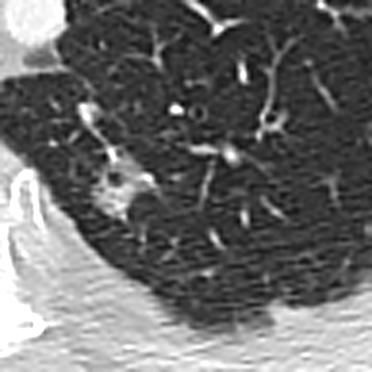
CT of the lungs, magnified axial image, lung window settings.
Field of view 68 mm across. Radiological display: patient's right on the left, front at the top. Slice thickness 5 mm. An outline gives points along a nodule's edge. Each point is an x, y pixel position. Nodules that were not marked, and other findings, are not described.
This slice shows a nodule of about 1.0 x 0.9 cm in the lung, surrounded by aerated lung. Outline: (109, 165) (96, 178) (93, 193) (108, 213) (122, 214) (134, 196) (148, 193) (148, 185) (133, 166).